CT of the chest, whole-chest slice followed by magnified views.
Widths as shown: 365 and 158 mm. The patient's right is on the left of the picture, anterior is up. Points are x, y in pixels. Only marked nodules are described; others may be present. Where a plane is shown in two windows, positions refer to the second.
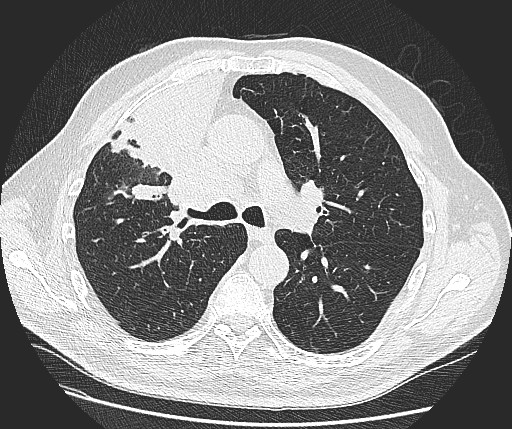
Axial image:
A solid mass is seen in the right lung, anteriorly; it measures about 107 x 66 mm on this slice. Position: (166, 132).
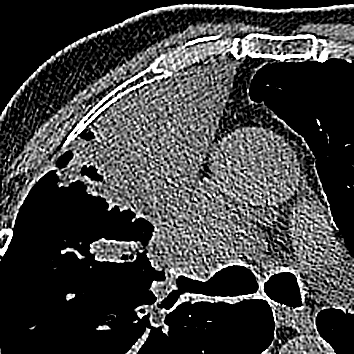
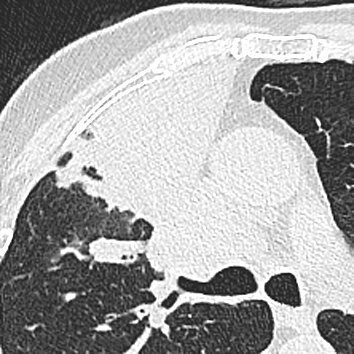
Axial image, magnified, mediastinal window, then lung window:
At this level it is about 107 x 66 mm. A small air space lies inside it, an air bronchogram or a cavity.
Summary: Solid mass in the right lung, up to 107 mm on these images.